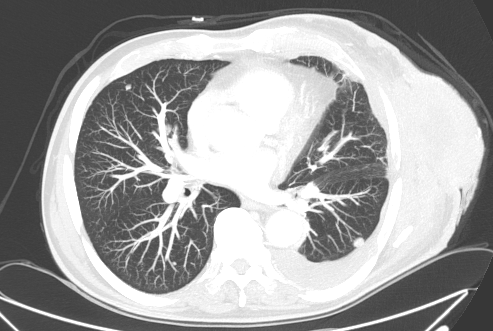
Thoracic CT, contrast-enhanced, axial MIP over 12 mm, lung window (level -600, width 1500 HU).
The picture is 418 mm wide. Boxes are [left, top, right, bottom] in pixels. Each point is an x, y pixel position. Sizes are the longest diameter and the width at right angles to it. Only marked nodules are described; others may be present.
Description: Four nodules are seen on this projection. (1) Lung nodule, 6 mm, in the mid zone of the right lung, anterior, within [126, 84, 132, 91]. (2) 12 by 11 mm solid lung nodule in the right mid lung, within [158, 123, 171, 134]. (3) Lung nodule, 4 mm, in the mid zone of the right lung, posterior, at (174, 263). (4) 12 by 9 mm solid lung nodule in the mid zone of the left lung, posteriorly, within [353, 238, 365, 248].
Impression: Multiple pulmonary nodules in both lungs, up to 12 mm here.